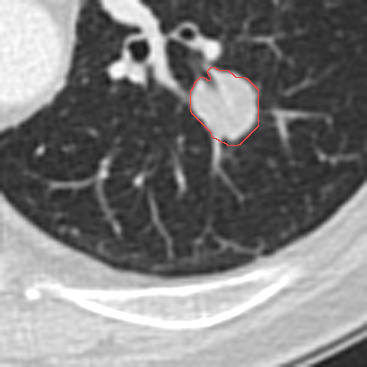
CT of the chest, magnified axial image, lung window.
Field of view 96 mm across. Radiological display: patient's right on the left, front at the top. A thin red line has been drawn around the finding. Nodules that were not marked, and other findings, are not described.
FINDINGS: Solid nodule in the lung, away from the chest wall, about 21 x 18 mm.
IMPRESSION: Solid nodule in the lung, 21 mm.